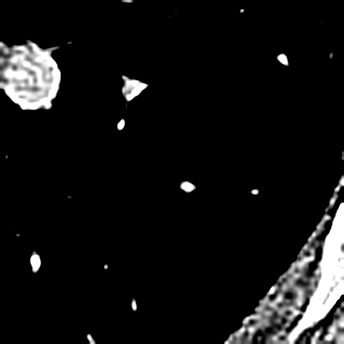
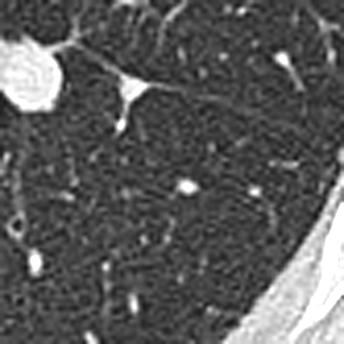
CT of the lungs, one nodule in several planes.
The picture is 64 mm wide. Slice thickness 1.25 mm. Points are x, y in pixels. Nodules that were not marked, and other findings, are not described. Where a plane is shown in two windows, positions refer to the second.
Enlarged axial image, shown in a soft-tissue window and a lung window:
There is a solid nodule in the lung, surrounded by aerated lung, measuring about 0.7 x 0.5 cm. Location on the image: (132, 91).
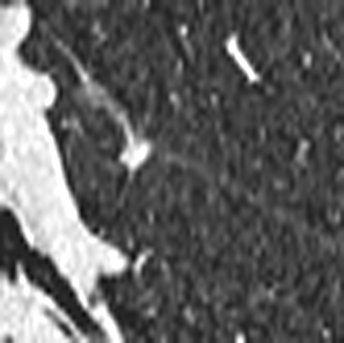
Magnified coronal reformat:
A solid nodule is seen in the lung; it measures about 0.5 x 0.4 cm on this plane. It lies at (136, 157).
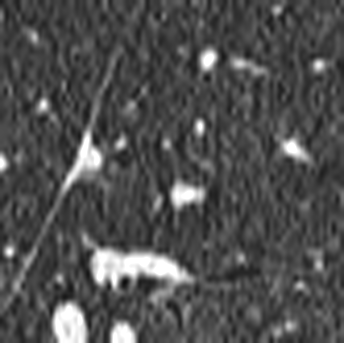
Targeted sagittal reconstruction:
This plane shows a solid nodule of about 0.6 x 0.4 cm in the lung. Position: (88, 157).
IMPRESSION: Solid nodule in the lung. It is 0.7 x 0.5 cm at its widest and spans 4 mm craniocaudally.